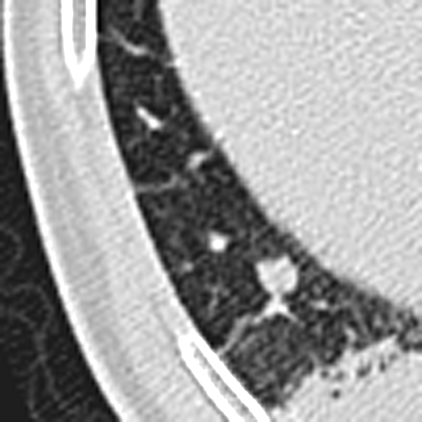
CT of the chest, three magnified axial slices from top to bottom, lung window (level -450, width 1500 HU).
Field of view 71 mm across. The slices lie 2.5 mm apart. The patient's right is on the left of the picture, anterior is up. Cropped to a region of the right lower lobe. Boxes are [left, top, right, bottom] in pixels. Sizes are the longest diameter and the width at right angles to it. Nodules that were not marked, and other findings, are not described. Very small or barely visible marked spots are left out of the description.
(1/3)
This slice shows a solid lung nodule of about 0.8 x 0.8 cm in the right lower lobe. Location on the image: [259, 259, 300, 300].
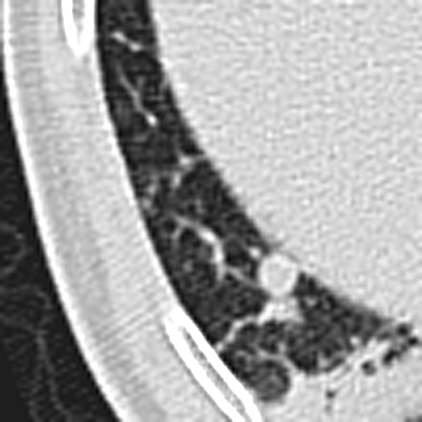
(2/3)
Solid lung nodule in the right lower lobe, about 1.2 x 0.8 cm. Position: [259, 259, 304, 325].
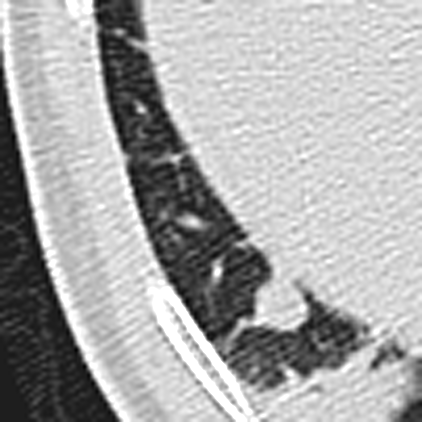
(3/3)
There is a solid lung nodule in the right lower lobe, measuring about 1.0 x 0.9 cm. It is of uniform soft-tissue density and hides the vessels within it. Location on the image: [255, 280, 312, 336].
Summary: Solid lung nodule in the right lower lobe, up to 1.2 cm on these images.